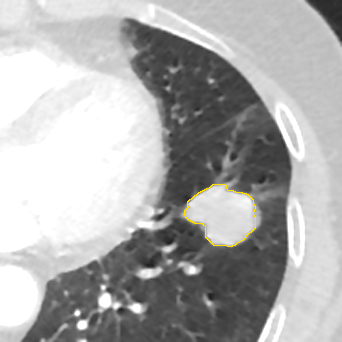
Chest CT, axial image, magnified, lung window settings.
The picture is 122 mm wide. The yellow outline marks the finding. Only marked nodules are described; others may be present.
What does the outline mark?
There is a solid nodule in the lung, measuring about 25 by 21 mm.
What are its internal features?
It is of uniform soft-tissue density and hides the vessels within it.